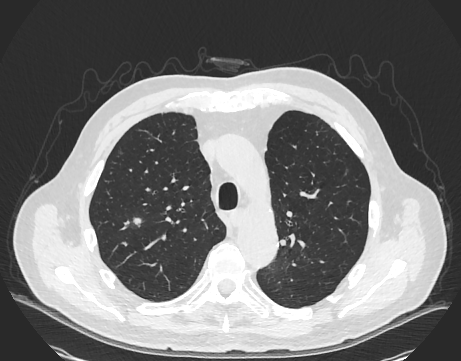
CT of the lungs, an overview slice, then enlarged views.
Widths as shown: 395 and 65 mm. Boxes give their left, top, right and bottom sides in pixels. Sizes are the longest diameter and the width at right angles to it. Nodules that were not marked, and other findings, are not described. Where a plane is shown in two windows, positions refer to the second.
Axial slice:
Solid pulmonary nodule in the right upper lobe, away from the chest wall, about 7 mm. Location on the image: left=133, top=218, right=141, bottom=224.
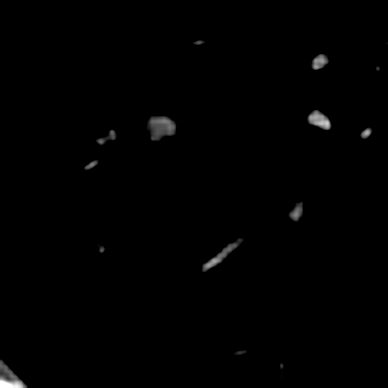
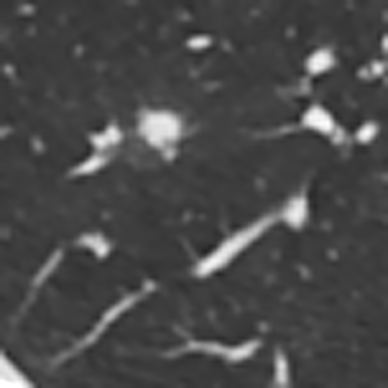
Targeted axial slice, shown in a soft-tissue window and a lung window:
There is a solid pulmonary nodule in the right upper lobe, away from the chest wall, measuring about 7 mm. It is of uniform soft-tissue density and hides the vessels within it. Position: left=138, top=112, right=181, bottom=147.
Summary: Solid pulmonary nodule in the right upper lobe. It measures 7 mm on its widest slice and 6 mm from top to bottom, volume about 150 mm³.